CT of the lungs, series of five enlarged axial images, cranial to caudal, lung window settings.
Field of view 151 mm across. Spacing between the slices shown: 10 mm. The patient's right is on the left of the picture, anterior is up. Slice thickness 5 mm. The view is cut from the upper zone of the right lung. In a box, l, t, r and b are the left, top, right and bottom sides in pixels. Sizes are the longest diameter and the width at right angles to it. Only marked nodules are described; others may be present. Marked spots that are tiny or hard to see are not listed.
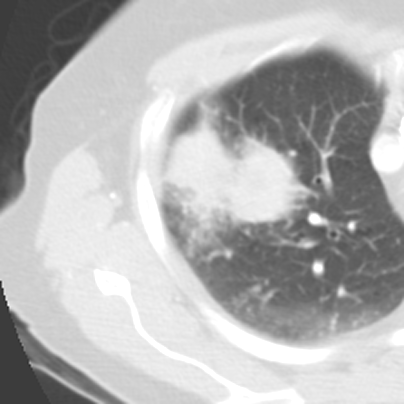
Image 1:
A solid mass is seen in the right upper lung; it measures about 56 by 53 mm on this slice. It lies within l=163, t=102, r=307, b=251.
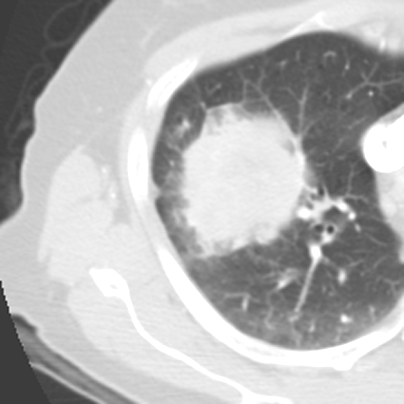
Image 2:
This slice shows a solid mass of about 61 by 50 mm in the upper zone of the right lung. It is dense throughout, with no ground-glass part. Position: l=176, t=105, r=311, b=260.
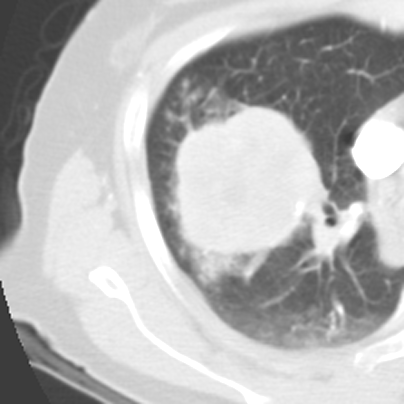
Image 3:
This slice shows a solid mass of about 72 by 60 mm in the right upper lung. It lies within l=168, t=105, r=330, b=287.
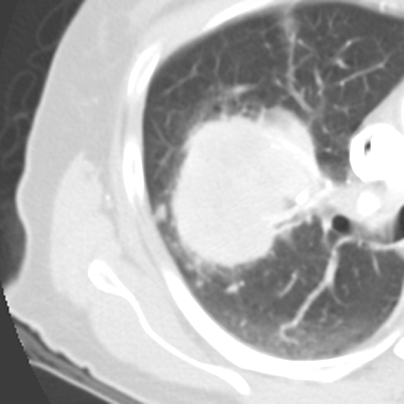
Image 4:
At least two lesions are seen on this slice. (1) Solid pulmonary nodule, 8 by 4 mm, in the right lung, within l=158, t=203, r=166, b=223. (2) Solid mass, 66 by 52 mm, in the right upper lung, within l=168, t=109, r=320, b=267.
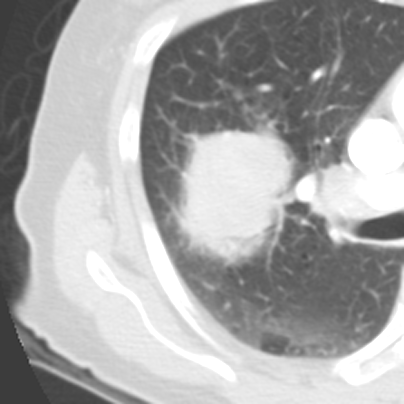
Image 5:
Solid mass in the right upper zone, about 57 by 44 mm. Location on the image: l=179, t=123, r=298, b=263.
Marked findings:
Multiple pulmonary lesions in the right lung.